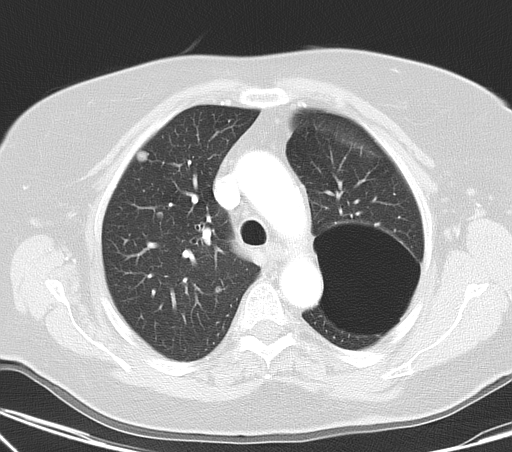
CT of the chest, axial image, lung window settings.
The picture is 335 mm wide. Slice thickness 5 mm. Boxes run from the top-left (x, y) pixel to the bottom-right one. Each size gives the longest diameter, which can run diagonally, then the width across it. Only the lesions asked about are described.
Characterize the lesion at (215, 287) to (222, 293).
Nodule in the right upper lung, away from the chest wall, about 5 mm.
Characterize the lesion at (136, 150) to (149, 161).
Nodule in the right upper lobe, anterior, close to the pleura, about 10 x 8 mm.